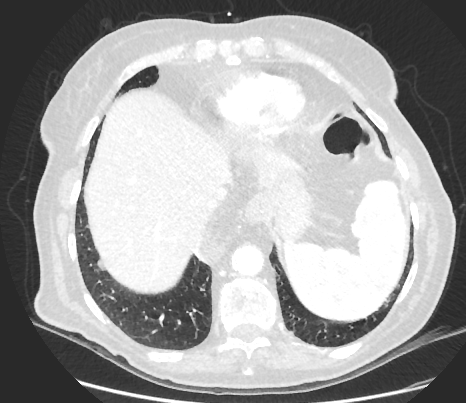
CT of the chest, contrast-enhanced, an overview slice, then enlarged views.
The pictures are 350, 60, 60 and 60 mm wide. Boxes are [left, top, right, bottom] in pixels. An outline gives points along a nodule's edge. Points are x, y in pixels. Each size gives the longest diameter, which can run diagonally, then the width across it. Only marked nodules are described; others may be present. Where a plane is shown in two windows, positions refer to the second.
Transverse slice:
Solid nodule in the right lower lobe, about 1.0 x 0.5 cm. Its bounding box is [98, 259, 106, 271].
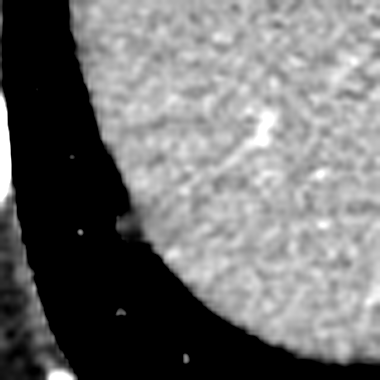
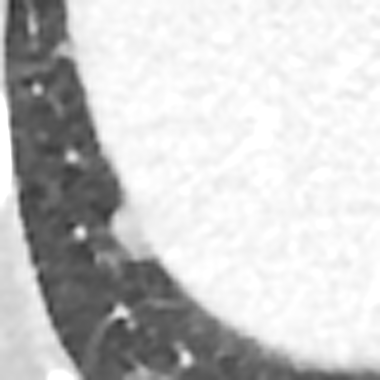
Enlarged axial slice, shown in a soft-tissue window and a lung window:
A solid nodule is seen in the right lower lobe; it measures about 1.0 x 0.5 cm on this slice. Its edge follows 125,205 114,234 136,265 148,265 155,253 132,207.
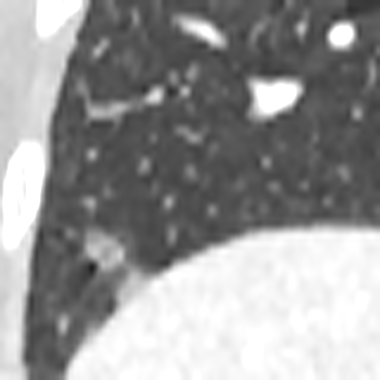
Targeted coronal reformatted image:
Two nodules are seen on this plane. (1) 0.6 x 0.5 cm solid nodule in the right lower lobe, outline 98,238 93,251 99,264 119,268 123,247 115,238. (2) 0.6 x 0.3 cm solid nodule in the right lower lobe, within [118, 269, 147, 300].
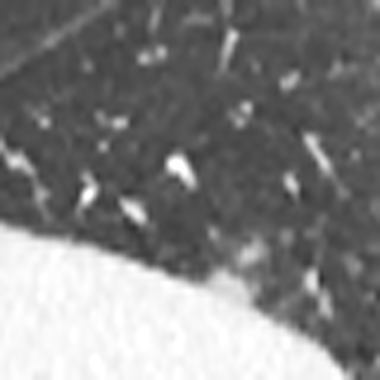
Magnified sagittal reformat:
An irregular nodule or cluster of touching nodules is seen in the right lower lobe; it measures about 1.1 x 0.7 cm on this plane. Its bounding box is [215, 238, 266, 300].
IMPRESSION: Solid nodule in the right lower lobe. It measures 1.0 x 0.5 cm on its widest slice and 10 mm from top to bottom, volume about 230 mm³.